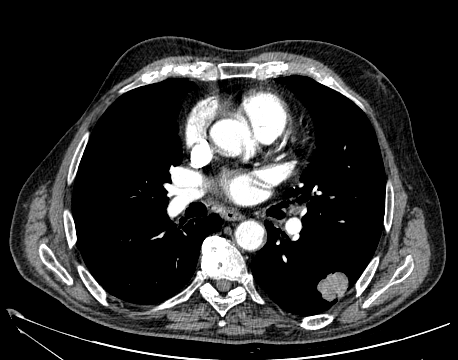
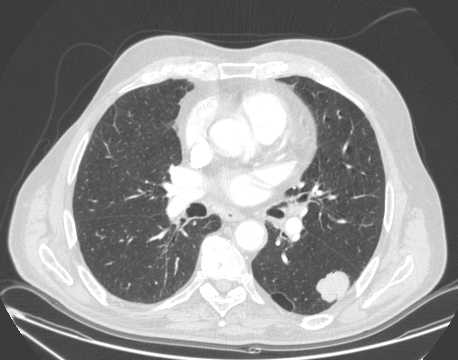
Thoracic CT with intravenous contrast, transverse slice, shown in a soft-tissue window and a lung window.
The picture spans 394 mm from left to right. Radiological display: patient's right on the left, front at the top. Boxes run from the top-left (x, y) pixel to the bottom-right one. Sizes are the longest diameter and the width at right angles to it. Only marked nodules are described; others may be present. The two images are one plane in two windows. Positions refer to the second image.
Description: There is a solid mass in the left lung, posterior, in contact with the chest wall pleura, measuring about 30 by 25 mm. On the soft-tissue window it remains visible, about 50 HU. It lies within (316, 272) to (349, 302).
Summary: 30 mm solid mass in the left lung.